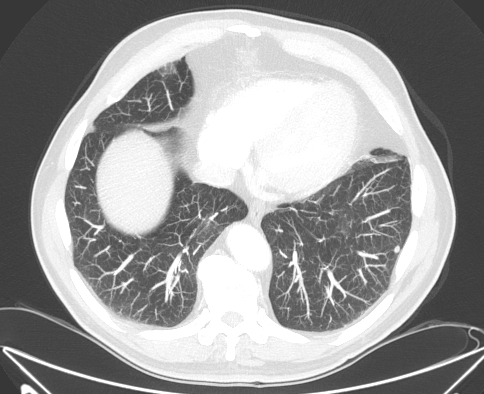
Chest CT, 11 mm axial MIP, lung window settings.
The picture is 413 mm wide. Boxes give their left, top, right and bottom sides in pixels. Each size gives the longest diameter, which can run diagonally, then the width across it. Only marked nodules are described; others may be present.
This projection shows an oval solid nodule of about 8 x 6 mm in the basal zone of the left lung. It lies within left=394, top=245, right=400, bottom=253.